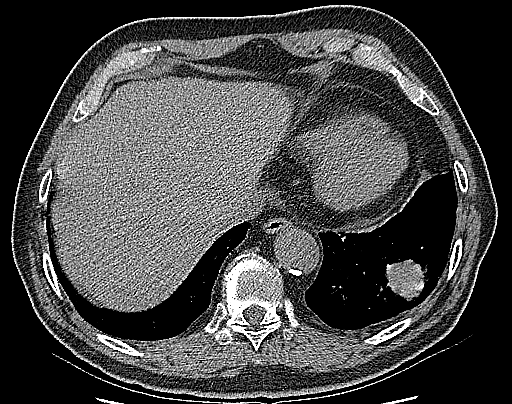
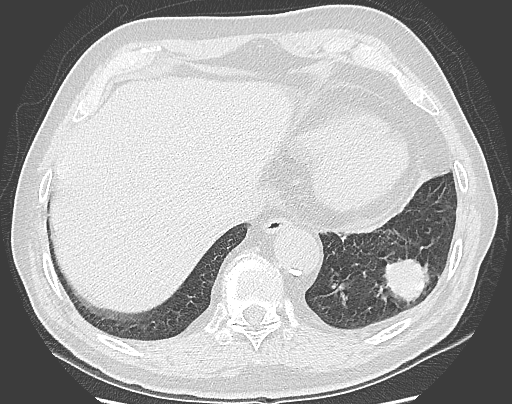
CT of the lungs, axial image, shown in a soft-tissue window and a lung window.
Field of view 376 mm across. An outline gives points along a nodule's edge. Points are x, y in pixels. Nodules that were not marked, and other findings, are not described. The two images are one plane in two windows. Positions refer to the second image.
This slice shows a solid mass of about 35 by 35 mm in the left basal lung. It is of uniform soft-tissue density and hides the vessels within it. On the soft-tissue window it remains visible, about 10 HU. Its edge follows 388,264 386,268 386,284 391,293 399,299 406,302 417,301 422,294 425,286 428,283 428,264 425,262 423,265 421,265 415,259 412,258.